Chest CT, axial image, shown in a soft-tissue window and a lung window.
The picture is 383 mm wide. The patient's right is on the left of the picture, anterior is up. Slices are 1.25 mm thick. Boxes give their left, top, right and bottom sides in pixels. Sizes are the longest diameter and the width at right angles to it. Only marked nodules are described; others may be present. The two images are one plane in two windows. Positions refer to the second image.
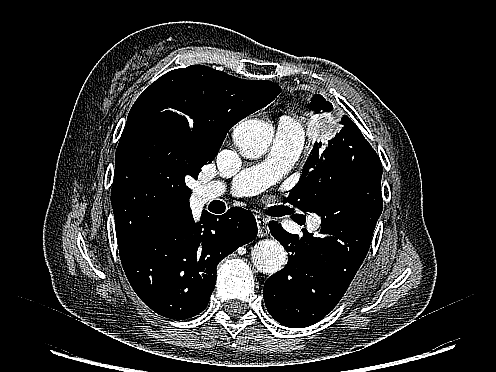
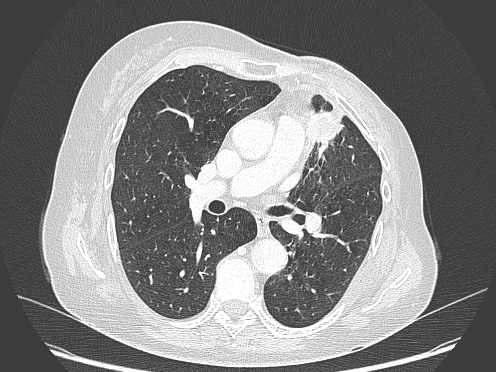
Findings: Solid mass in the left lung, anteriorly, about 32 by 23 mm. It is of soft-tissue attenuation, about 100 HU. Its bounding box is left=308, top=106, right=344, bottom=142.
IMPRESSION: Solid mass in the left lung, 32 mm.